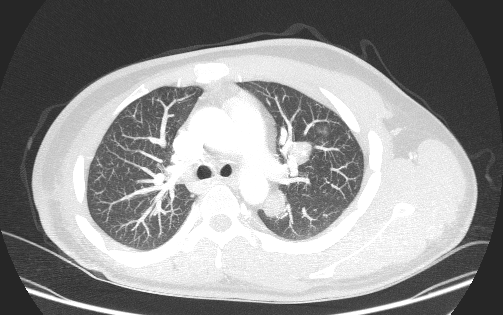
CT of the chest, contrast-enhanced, axial maximum intensity projection, 10 mm slab, lung window settings.
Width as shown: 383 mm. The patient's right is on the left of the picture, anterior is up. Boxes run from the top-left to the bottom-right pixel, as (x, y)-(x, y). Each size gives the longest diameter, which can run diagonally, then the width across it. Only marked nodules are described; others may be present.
{"findings": "Two nodules are seen on this projection. (1) 22 x 17 mm solid nodule in the mid zone of the left lung, posterior, within (263, 190)-(285, 217). (2) Solid nodule, 22 x 19 mm, in the left lung, within (284, 141)-(311, 164).", "impression": "Multiple pulmonary nodules in the left lung, up to 22 mm here."}